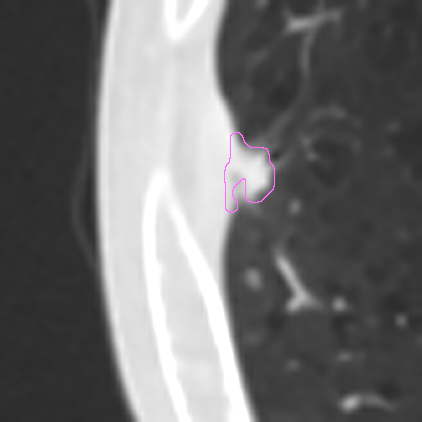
Thoracic CT, axial image, magnified, lung window settings.
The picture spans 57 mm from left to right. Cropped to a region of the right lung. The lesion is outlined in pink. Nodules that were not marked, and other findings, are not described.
FINDINGS: Irregular nodule or cluster of touching nodules in the right lung, abutting the pleura, about 10 by 6 mm.